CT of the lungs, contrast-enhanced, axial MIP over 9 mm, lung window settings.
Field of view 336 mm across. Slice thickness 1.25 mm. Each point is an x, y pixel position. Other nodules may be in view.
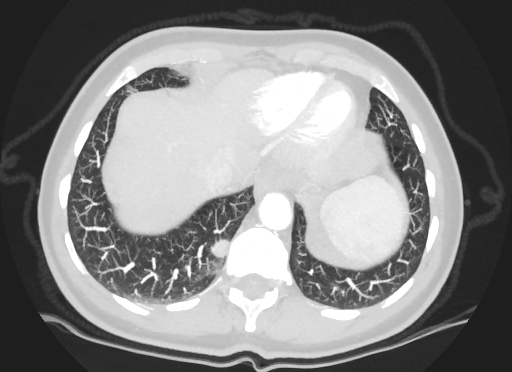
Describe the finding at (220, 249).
Solid nodule in the right basal lung, posteriorly, about 15 x 12 mm.